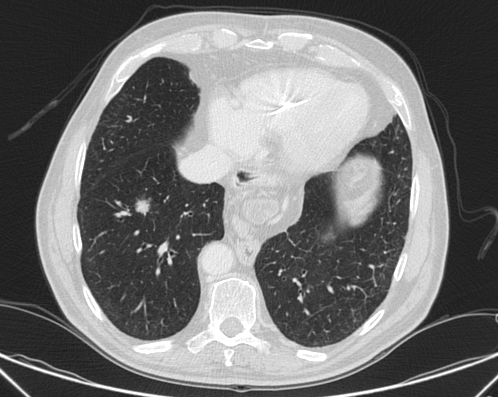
CT of the chest, contrast-enhanced, series of six axial images, cranial to caudal, lung window.
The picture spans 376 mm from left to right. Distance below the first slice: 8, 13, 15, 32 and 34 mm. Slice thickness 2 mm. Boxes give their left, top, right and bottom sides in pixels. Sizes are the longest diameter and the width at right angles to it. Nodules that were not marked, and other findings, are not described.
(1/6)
There is a solid nodule in the right lower lung, away from the chest wall, measuring about 13 by 12 mm. Location on the image: left=135, top=200, right=149, bottom=216.
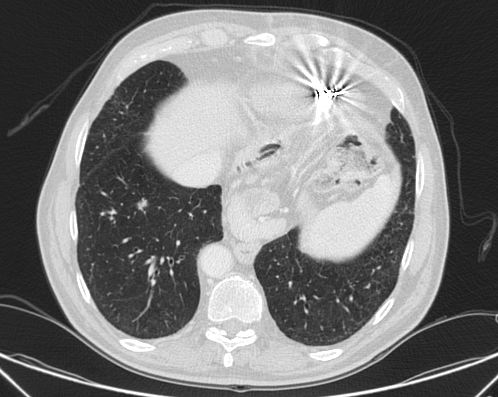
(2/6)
Solid nodule in the right lower zone, about 7 mm. It is larger on the slices above. Position: left=139, top=200, right=147, bottom=208.
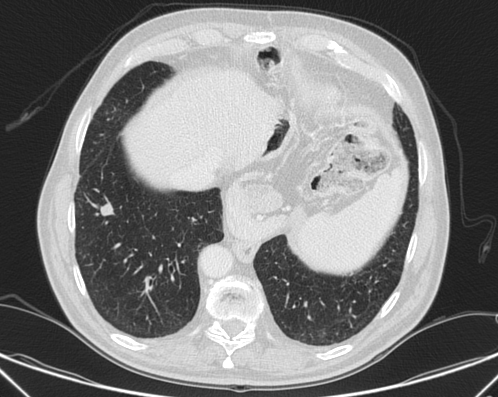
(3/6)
Solid nodule in the lower zone of the right lung, away from the chest wall, about 12 by 11 mm. Position: left=99, top=201, right=113, bottom=215.
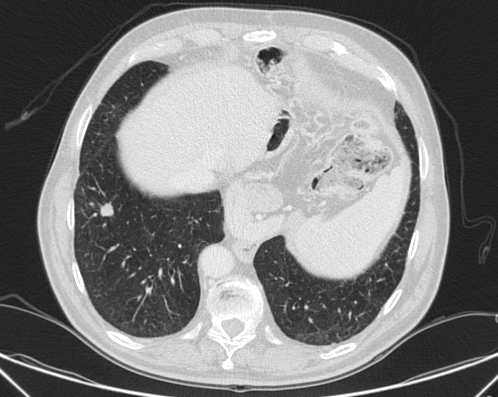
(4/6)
Solid nodule in the right lower lung, surrounded by aerated lung, about 13 by 11 mm. It is dense throughout, with no ground-glass part. Location on the image: left=100, top=202, right=113, bottom=217.
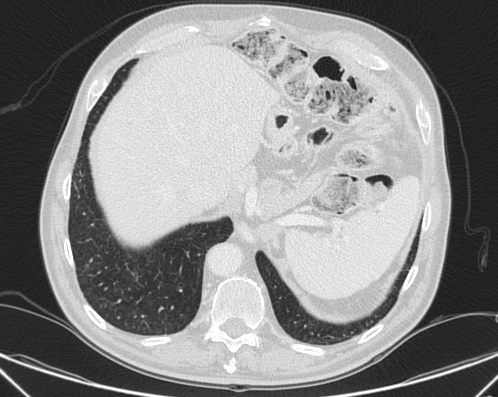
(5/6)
No nodule is recorded at this level.
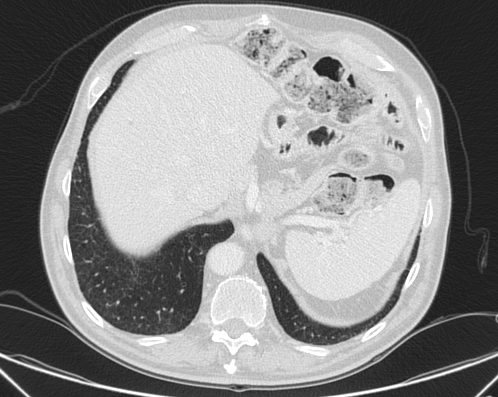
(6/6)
No marked nodule on this slice.
Summary: Two nodules are seen on these slices in the right lung.